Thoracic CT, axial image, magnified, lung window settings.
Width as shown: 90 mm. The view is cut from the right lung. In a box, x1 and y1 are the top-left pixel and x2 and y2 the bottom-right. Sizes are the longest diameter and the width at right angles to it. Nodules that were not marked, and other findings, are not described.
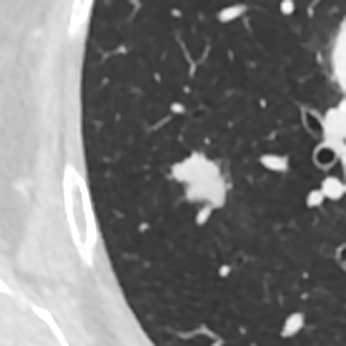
There is a solid nodule in the right lung, measuring about 17 x 13 mm. Position: x1=170 y1=150 x2=225 y2=207.